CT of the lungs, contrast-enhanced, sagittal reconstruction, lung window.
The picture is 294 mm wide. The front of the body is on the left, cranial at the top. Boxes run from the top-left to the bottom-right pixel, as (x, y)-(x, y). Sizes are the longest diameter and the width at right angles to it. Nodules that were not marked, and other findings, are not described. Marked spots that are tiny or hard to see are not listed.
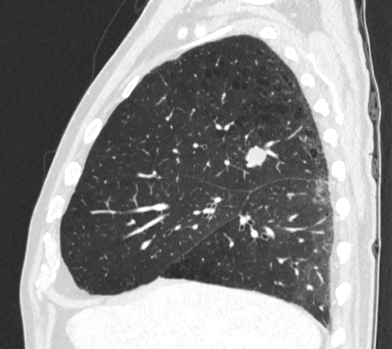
A solid nodule is seen in the lung; it measures about 22 x 15 mm on this plane. It is dense throughout, with no ground-glass part. Location on the image: (246, 148)-(274, 166).